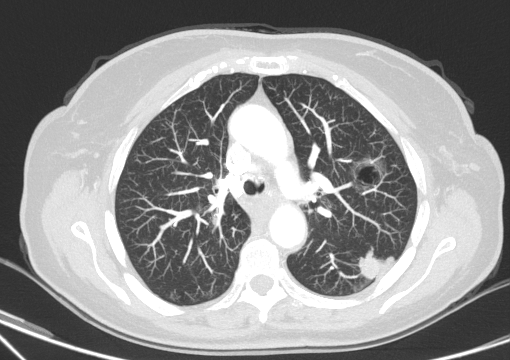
CT of the chest, contrast-enhanced, axial maximum intensity projection, 11 mm slab, lung window settings.
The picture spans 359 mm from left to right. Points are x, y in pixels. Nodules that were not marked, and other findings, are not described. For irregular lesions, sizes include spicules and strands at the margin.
- Findings: Irregular solid pulmonary nodule in the left lung, posteriorly, about 3.0 x 2.4 cm.
- Position: (370, 267).
- Impression: Solid pulmonary nodule in the left lung, 3.0 cm.